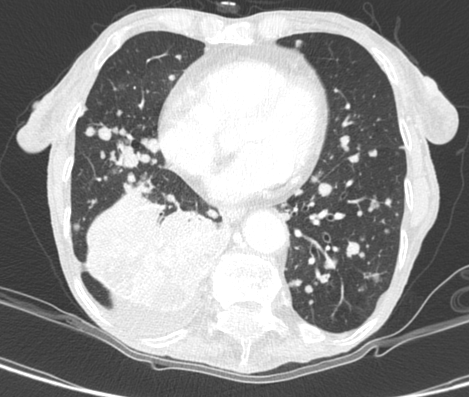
Thoracic CT, axial image, lung window settings.
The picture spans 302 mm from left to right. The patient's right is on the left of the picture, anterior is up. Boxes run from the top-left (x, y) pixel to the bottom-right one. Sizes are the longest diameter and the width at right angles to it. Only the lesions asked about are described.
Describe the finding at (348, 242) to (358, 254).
Solid nodule in the left lower lobe, posterior, about 9 mm.